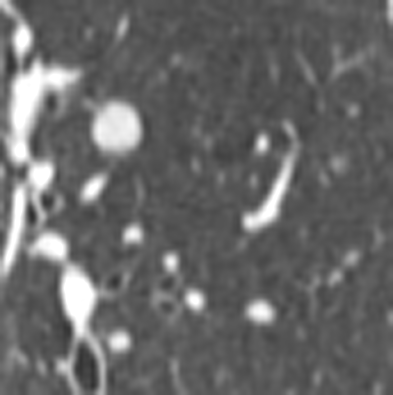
Thoracic CT, magnified coronal reformatted image, lung window (level -600, width 1500 HU).
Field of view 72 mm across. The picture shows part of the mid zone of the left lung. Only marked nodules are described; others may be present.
Solid pulmonary nodule in the left mid zone, about 12 by 10 mm.